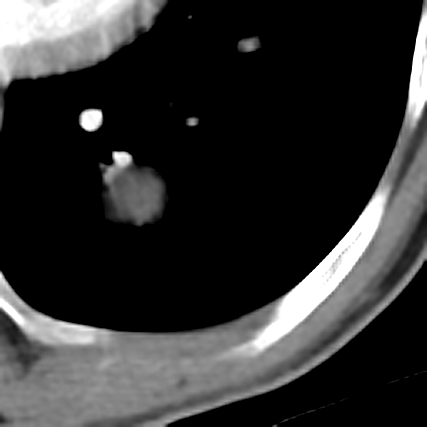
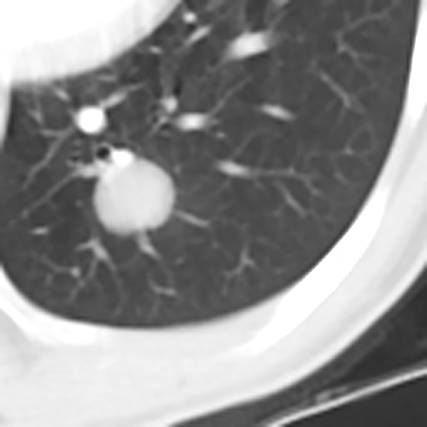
Chest CT, axial slice, magnified, shown in a soft-tissue window and a lung window.
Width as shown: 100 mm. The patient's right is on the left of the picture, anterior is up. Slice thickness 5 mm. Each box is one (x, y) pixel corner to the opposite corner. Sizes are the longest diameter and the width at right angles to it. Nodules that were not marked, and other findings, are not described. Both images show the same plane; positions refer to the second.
There is a rounded solid nodule in the lung, away from the chest wall, measuring about 21 x 19 mm. It is of uniform soft-tissue density and hides the vessels within it. Its bounding box is (97, 157) to (179, 239).